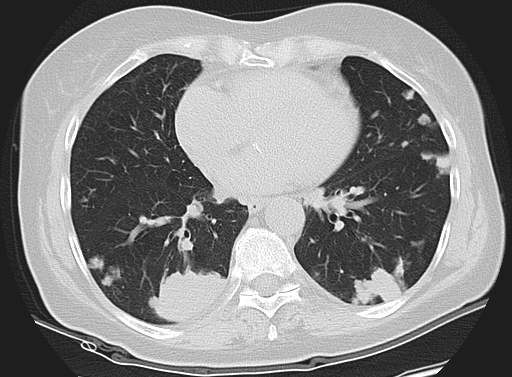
CT of the chest, an overview slice, then enlarged views.
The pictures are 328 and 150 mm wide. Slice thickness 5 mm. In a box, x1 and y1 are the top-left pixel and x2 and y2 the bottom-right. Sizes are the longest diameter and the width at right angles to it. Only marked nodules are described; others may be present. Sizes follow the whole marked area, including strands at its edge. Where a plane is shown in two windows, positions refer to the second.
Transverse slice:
This slice shows at least eight lesions. (1) Nodule, 12 by 10 mm, in the lower zone of the right lung, posteriorly, against the costal pleura, within x1=88 y1=256 x2=102 y2=273. (2) Solid nodule, 16 by 11 mm, in the right lower lobe, posterior, within x1=102 y1=265 x2=121 y2=286. (3) 53 by 31 mm solid mass in the right lower lobe, posterior, within x1=148 y1=271 x2=226 y2=322. (4) Group of merging nodules or irregular mass, 42 by 27 mm, in the left lower lobe, posteriorly, within x1=351 y1=259 x2=406 y2=305. (5) 7 mm nodule in the left lower zone, anteriorly, against the costal pleura, within x1=405 y1=91 x2=414 y2=99. (6) 8 mm nodule in the lower zone of the left lung, anterior, within x1=418 y1=114 x2=429 y2=125. (7) 10 by 5 mm nodule in the left lower lung, within x1=421 y1=154 x2=435 y2=161. (8) 14 by 11 mm nodule in the left lower lung, within x1=435 y1=154 x2=450 y2=174.
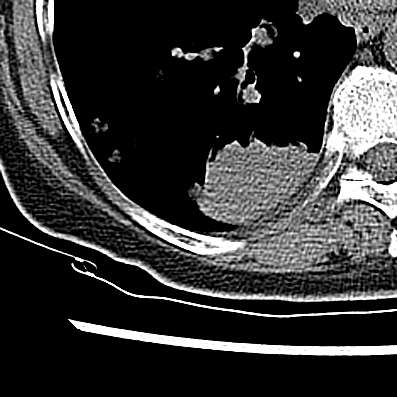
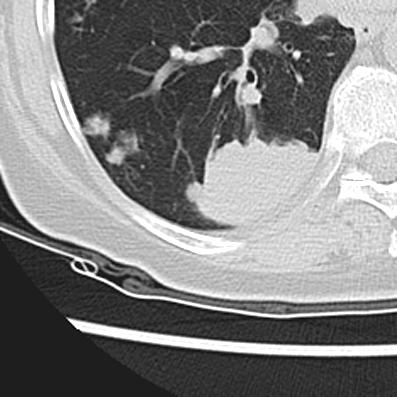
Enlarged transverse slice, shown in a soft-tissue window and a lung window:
There are three pulmonary lesions on this slice. (1) 12 by 10 mm nodule, in contact with the chest wall pleura, within x1=83 y1=114 x2=108 y2=143. (2) 16 by 11 mm solid nodule, within x1=107 y1=129 x2=140 y2=165. (3) Solid mass, 53 by 31 mm, within x1=186 y1=139 x2=318 y2=226.
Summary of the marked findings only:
Multiple pulmonary lesions in both lungs.